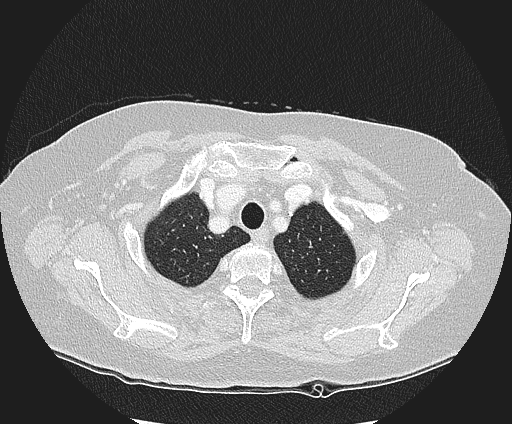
CT of the lungs, series of four axial images, cranial to caudal, lung window settings.
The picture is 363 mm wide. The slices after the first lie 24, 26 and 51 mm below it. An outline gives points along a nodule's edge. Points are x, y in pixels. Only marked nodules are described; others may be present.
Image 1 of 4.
No nodule is marked on this slice.
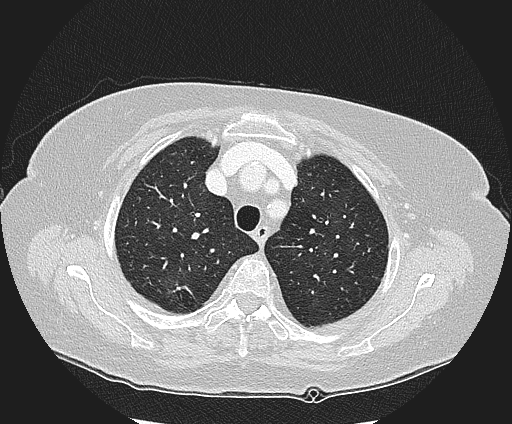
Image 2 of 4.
Solid nodule in the right upper zone, posterior, about 0.6 x 0.3 cm. Its edge follows 180,288 177,287 177,289 173,292 175,292 177,289 180,290 179,289.
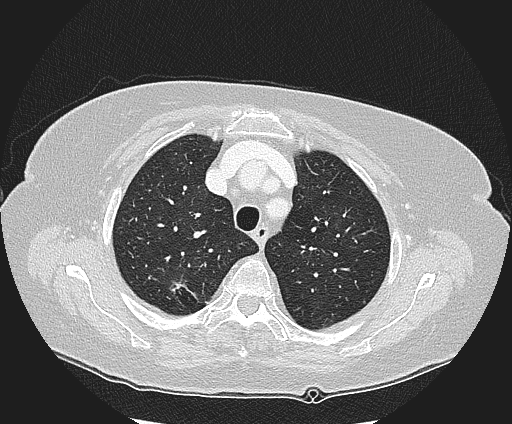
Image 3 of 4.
The nodule measures about 1.0 x 0.6 cm here. Its edge follows 171,290 175,292 176,289 178,289 181,286 184,286 175,283 177,287.
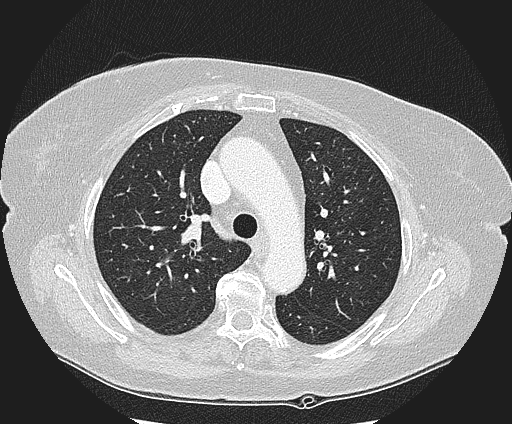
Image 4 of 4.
No nodule is recorded at this level.
Impression: Solid nodule in the upper zone of the right lung, up to 1.0 cm on these images.